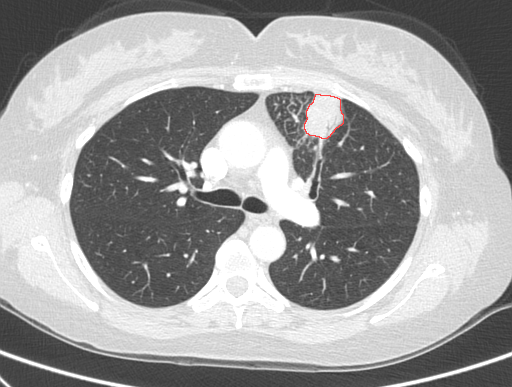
CT of the lungs with intravenous contrast, axial image, lung window settings.
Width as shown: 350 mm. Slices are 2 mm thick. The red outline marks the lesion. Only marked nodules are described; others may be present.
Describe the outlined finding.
This slice shows a solid mass of about 31 by 26 mm in the left lung, anteriorly.